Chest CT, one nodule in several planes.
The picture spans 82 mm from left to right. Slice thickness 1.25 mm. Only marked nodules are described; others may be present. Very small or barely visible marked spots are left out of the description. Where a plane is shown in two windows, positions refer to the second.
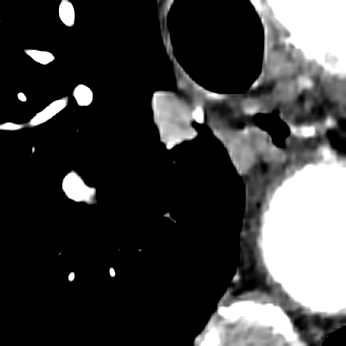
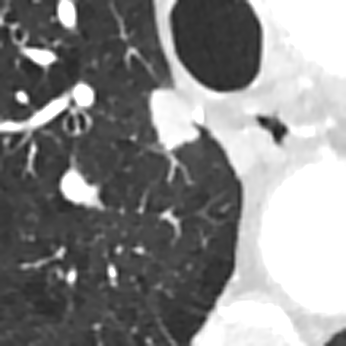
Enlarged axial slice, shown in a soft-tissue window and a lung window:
A solid nodule is seen in the lung, against the mediastinum or hilum; it measures about 1.6 x 1.1 cm on this slice. It is dense throughout, with no ground-glass part. On the soft-tissue window it remains visible, about 90 HU.
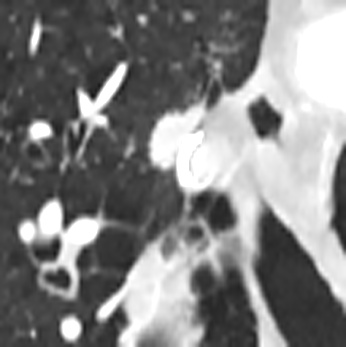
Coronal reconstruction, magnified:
A solid nodule is seen in the lung; it measures about 1.8 x 0.8 cm on this plane.
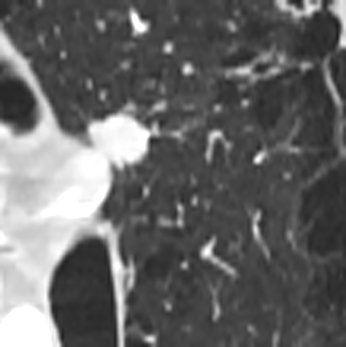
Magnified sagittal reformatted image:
Solid nodule in the lung, about 1.4 x 1.2 cm.
Summary: Solid nodule in the lung. It has a volume of about 1.1 mL and a craniocaudal extent of 14 mm.